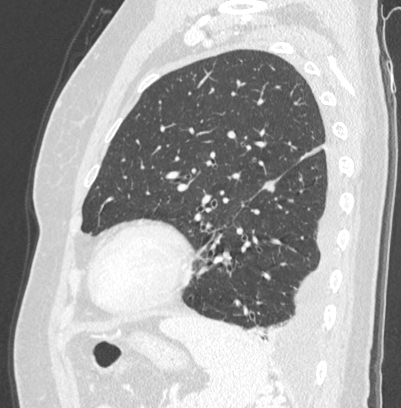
Thoracic CT with intravenous contrast, sagittal reformatted image, lung window settings.
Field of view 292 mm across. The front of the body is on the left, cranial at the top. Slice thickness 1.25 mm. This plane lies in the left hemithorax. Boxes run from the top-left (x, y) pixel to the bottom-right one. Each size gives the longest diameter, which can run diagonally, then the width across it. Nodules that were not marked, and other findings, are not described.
This plane shows a solid nodule of about 10 by 10 mm in the left mid lung, posterior. It is dense throughout, with no ground-glass part. Location on the image: (263, 180) to (275, 191).